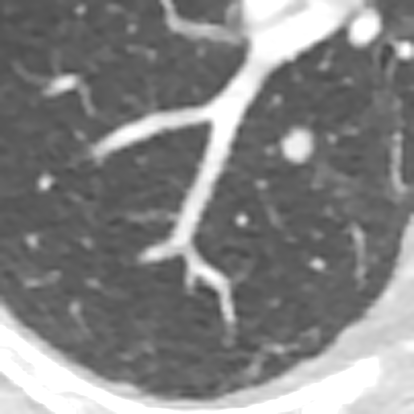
Thoracic CT, enlarged axial slice, lung window (level -600, width 1600 HU).
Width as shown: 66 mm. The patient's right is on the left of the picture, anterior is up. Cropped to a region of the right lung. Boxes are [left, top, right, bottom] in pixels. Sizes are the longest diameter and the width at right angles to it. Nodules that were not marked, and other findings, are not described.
Findings: Solid lung nodule in the right lung, surrounded by aerated lung, about 5 mm. It lies within [287, 131, 315, 163].